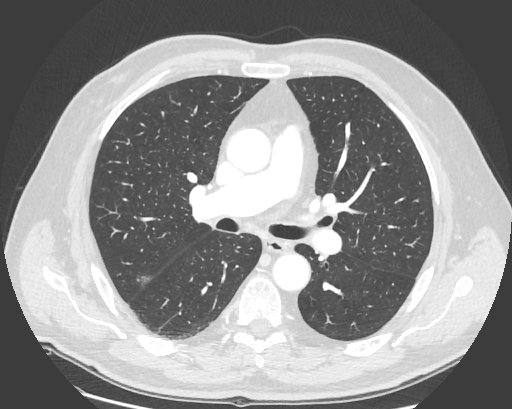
CT of the lungs, whole-chest slice followed by magnified views.
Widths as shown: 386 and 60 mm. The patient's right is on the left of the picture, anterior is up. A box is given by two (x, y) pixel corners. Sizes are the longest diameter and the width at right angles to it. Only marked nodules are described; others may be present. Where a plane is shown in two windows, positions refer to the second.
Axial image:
This slice shows a subsolid nodule of about 1.2 x 0.8 cm in the mid zone of the right lung, posterior, surrounded by aerated lung. Its bounding box is (136, 276)-(151, 286).
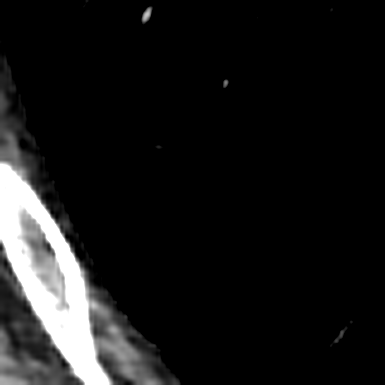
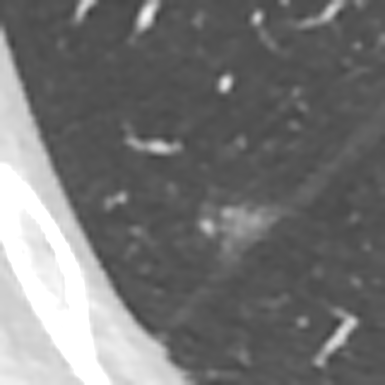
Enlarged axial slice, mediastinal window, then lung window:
Oval subsolid nodule in the lung, away from the chest wall, about 1.2 x 0.8 cm. It lies within (197, 207)-(273, 259).
IMPRESSION: Subsolid nodule in the right mid lung, up to 1.2 cm on these images.